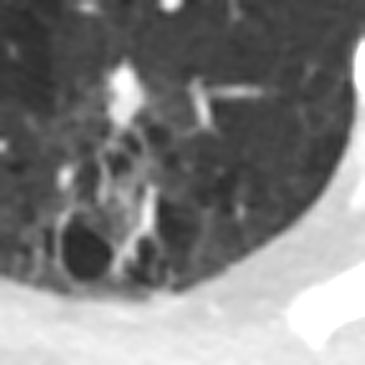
CT of the chest, enlarged axial slice, lung window (level -550, width 1400 HU).
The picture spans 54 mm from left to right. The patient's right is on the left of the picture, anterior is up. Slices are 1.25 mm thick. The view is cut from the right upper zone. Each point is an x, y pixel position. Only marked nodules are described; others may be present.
Solid lung nodule in the right upper lung, about 8 x 5 mm. Position: (131, 102).